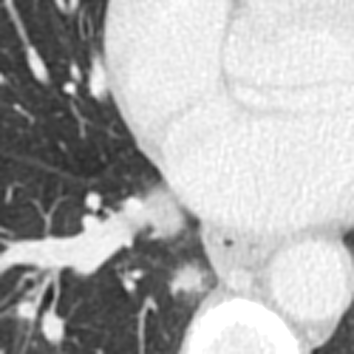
Chest CT, transverse slice, magnified, lung window.
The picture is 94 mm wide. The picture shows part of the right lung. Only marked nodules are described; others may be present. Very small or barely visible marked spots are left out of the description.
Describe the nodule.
Rounded solid lesion in the right lung, about 12 x 12 mm.